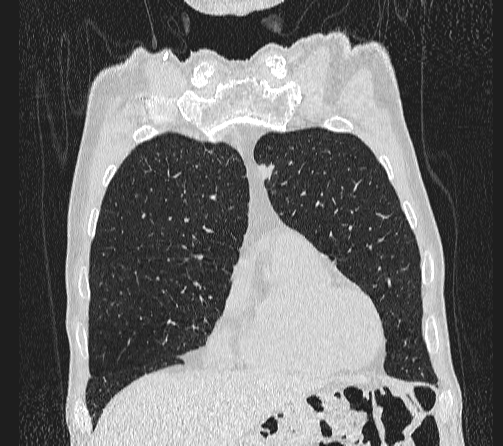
Thoracic CT, coronal reformatted image, lung window.
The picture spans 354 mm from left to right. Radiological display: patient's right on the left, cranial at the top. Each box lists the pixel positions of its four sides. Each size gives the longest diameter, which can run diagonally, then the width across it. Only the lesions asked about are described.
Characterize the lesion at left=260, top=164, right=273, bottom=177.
Solid pulmonary nodule, about 1.1 x 1.0 cm.